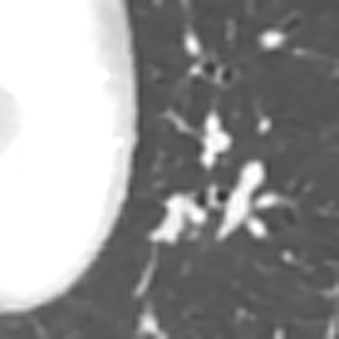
CT of the lungs, magnified axial image, lung window (level -600, width 1600 HU).
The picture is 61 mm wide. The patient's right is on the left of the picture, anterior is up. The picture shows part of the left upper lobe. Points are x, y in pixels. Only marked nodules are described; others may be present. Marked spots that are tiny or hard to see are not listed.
On this image: A solid lesion is seen in the left upper lobe; it measures about 6 by 3 mm on this slice. This slice passes near its upper edge. Location on the image: (172, 230).